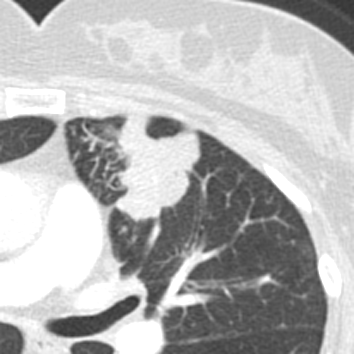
Thoracic CT, axial image, magnified, lung window settings.
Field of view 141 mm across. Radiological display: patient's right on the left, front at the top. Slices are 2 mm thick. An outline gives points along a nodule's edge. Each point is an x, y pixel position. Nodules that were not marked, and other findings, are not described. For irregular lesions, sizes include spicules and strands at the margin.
{"findings": "A lobulated or irregular solid mass is seen in the lung; it measures about 4.2 x 3.6 cm on this slice.", "appearance": "It is of uniform soft-tissue density and hides the vessels within it.", "position": "Its edge follows 136,119 120,132 131,164 122,176 127,193 117,207 129,216 152,216 181,198 186,176 198,161 198,144 191,134 167,141 147,135 145,119.", "impression": "4.2 cm solid mass in the lung."}